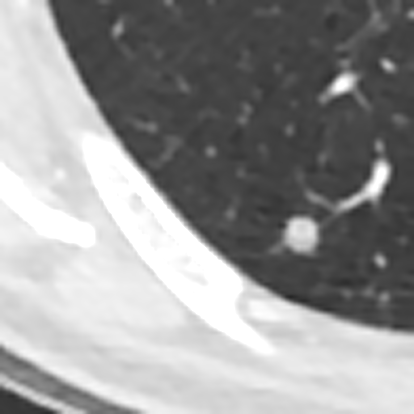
Thoracic CT, targeted transverse slice, lung window (level -550, width 1400 HU).
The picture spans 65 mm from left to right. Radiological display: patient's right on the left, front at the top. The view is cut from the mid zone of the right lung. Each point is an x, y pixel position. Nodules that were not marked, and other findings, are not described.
On this image: A solid lung nodule is seen in the mid zone of the right lung, subpleural; it measures about 0.7 x 0.6 cm on this slice. Position: (303, 239).
Conclusion: Mid zone of the right lung: solid lung nodule, mean diameter 0.6 cm.